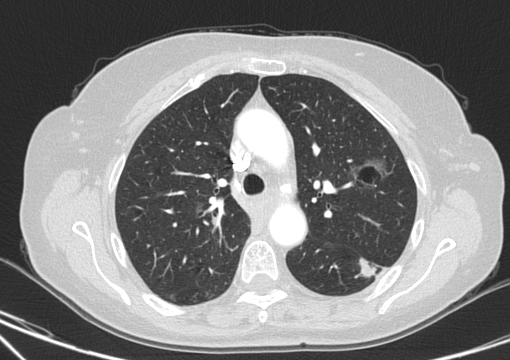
CT of the chest, contrast-enhanced, series of four axial images, cranial to caudal, lung window settings.
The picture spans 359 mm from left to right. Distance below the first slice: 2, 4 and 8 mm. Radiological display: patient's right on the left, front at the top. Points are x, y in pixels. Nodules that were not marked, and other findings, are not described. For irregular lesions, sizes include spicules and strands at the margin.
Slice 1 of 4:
There is a solid pulmonary nodule in the left lung, posterior, measuring about 18 by 15 mm. It lies at (366, 271).
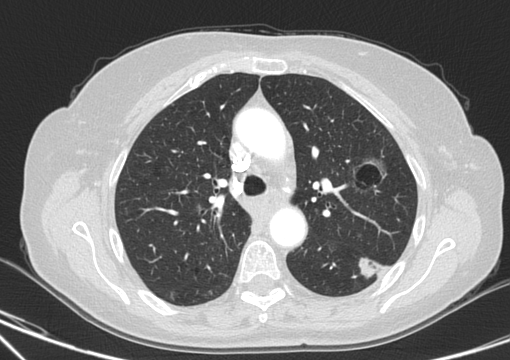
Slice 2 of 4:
It measures about 20 by 15 mm on this slice. It lies at (369, 269).
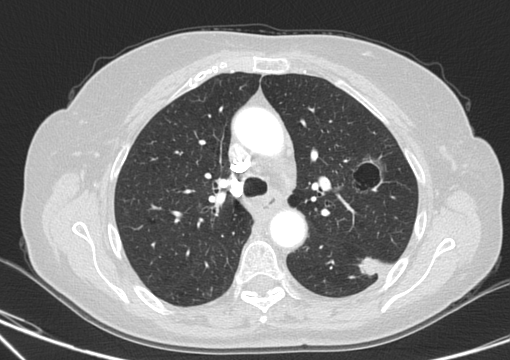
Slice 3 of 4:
The pulmonary nodule measures about 24 by 15 mm here. It is of uniform soft-tissue density and hides the vessels within it. Position: (369, 266).
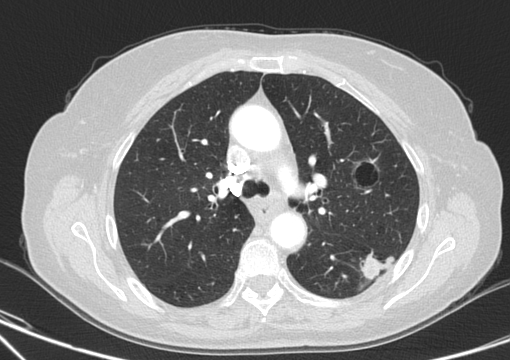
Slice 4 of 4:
At this level it is about 26 by 21 mm. Position: (370, 267).
IMPRESSION: Solid pulmonary nodule in the left lung, up to 26 mm on these images.